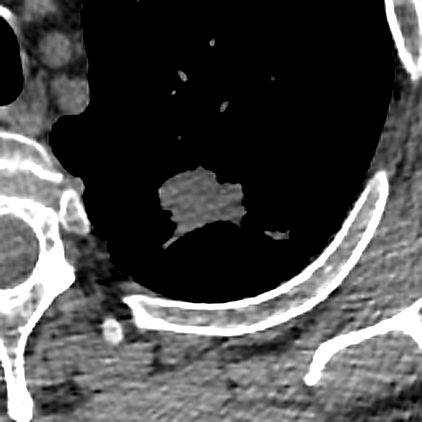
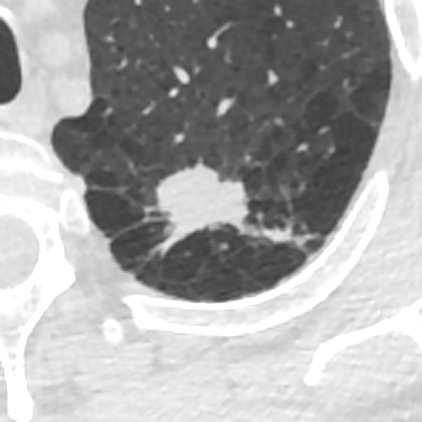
CT of the chest, axial slice, magnified, mediastinal window, then lung window.
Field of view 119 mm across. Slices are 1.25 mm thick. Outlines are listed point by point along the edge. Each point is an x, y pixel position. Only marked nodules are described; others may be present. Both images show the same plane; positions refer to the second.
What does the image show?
Solid mass in the lung, close to the pleura, about 32 x 22 mm.
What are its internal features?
It is of uniform soft-tissue density and hides the vessels within it. It lies about 6 mm from the chest wall pleura.
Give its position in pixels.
Its edge follows 161,183 158,208 178,239 183,241 225,226 233,226 251,236 260,235 244,221 250,213 250,201 241,182 234,179 223,182 216,170 196,164.